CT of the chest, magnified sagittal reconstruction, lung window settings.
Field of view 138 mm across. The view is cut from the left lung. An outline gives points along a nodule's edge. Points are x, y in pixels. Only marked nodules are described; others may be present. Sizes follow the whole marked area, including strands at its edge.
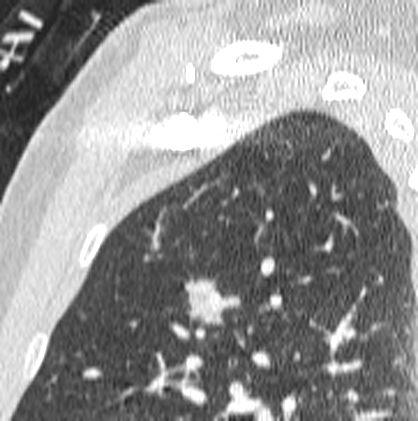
{"findings": "There is a lobulated or irregular solid nodule in the left lung, measuring about 1.8 x 1.4 cm.", "position": "(189, 281) (191, 318) (219, 321) (223, 310) (239, 304) (238, 300) (221, 299) (214, 289) (214, 281)."}